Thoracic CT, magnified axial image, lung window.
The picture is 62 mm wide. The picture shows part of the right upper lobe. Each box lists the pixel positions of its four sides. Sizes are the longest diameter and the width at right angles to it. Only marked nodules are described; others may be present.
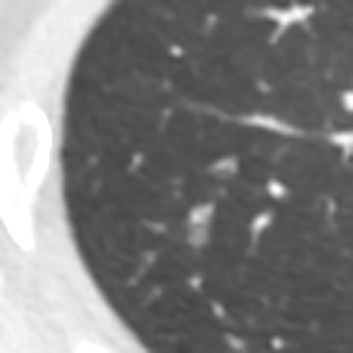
{"findings": "Pulmonary nodule in the right upper lobe, surrounded by aerated lung, about 5 mm.", "position": "It lies within left=189, top=224, right=211, bottom=250.", "impression": "5 mm pulmonary nodule in the right upper lobe."}